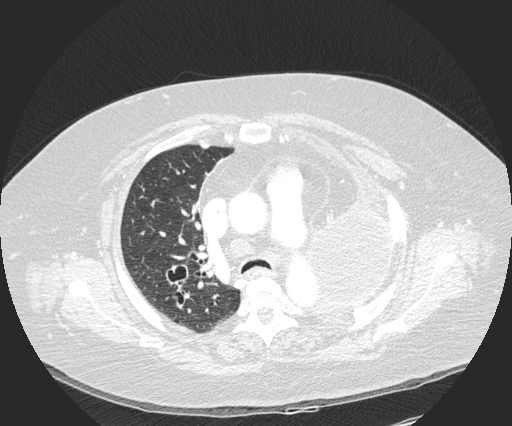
Chest CT, contrast-enhanced, axial slice, lung window.
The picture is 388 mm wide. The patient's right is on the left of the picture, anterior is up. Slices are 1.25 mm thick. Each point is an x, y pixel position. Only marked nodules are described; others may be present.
There is a solid nodule in the lung, anteriorly, measuring about 6 x 4 mm. This slice passes near its upper edge. It lies at (205, 147).